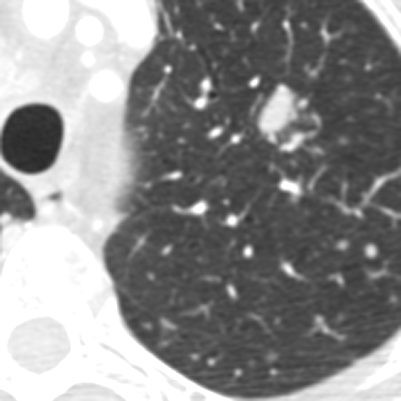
CT of the chest, six magnified axial slices from top to bottom, lung window (level -550, width 1400 HU).
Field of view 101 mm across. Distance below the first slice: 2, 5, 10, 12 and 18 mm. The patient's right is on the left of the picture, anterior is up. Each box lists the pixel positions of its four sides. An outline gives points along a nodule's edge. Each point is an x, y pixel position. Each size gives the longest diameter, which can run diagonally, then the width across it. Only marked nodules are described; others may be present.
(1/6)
A solid nodule is seen in the lung; it measures about 1.3 x 0.8 cm on this slice. Location on the image: left=258, top=92, right=294, bottom=137.
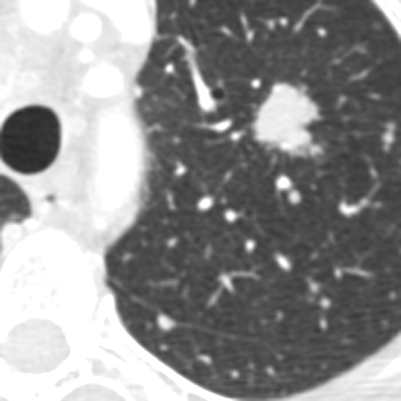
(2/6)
Two nodules are seen on this slice. (1) 0.4 x 0.2 cm nodule, within left=158, top=317, right=171, bottom=326. (2) Solid nodule, 1.8 x 1.7 cm, within left=258, top=84, right=319, bottom=147.
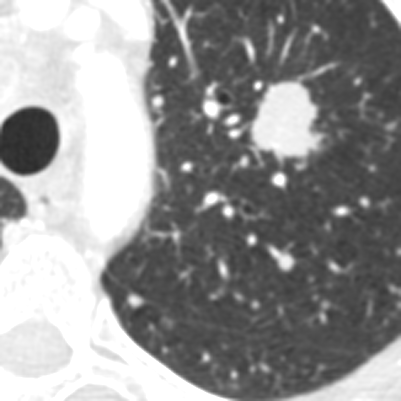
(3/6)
There are two pulmonary nodules on this slice. (1) Nodule, 0.5 x 0.4 cm, outline (131, 291) (128, 303) (141, 306) (142, 297). (2) Solid nodule, 2.1 x 1.9 cm, surrounded by aerated lung, within left=253, top=84, right=316, bottom=156.
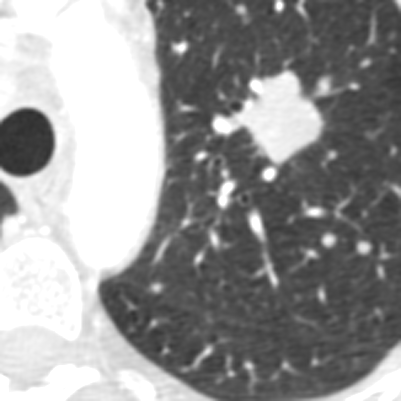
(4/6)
A solid nodule is seen in the lung, away from the chest wall; it measures about 2.2 x 2.0 cm on this slice. Location on the image: left=244, top=76, right=319, bottom=161.
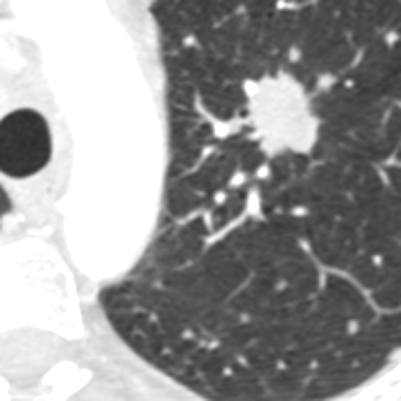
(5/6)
There is a solid nodule in the lung, away from the chest wall, measuring about 2.1 x 1.7 cm. It is dense throughout, with no ground-glass part. Its bounding box is left=253, top=76, right=316, bottom=154.
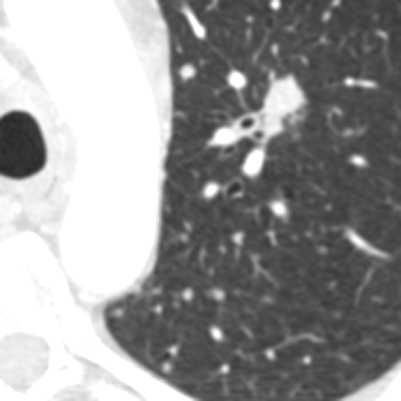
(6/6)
Solid nodule in the lung, about 1.1 x 1.0 cm. Location on the image: left=267, top=76, right=307, bottom=115.
IMPRESSION: Multiple pulmonary nodules.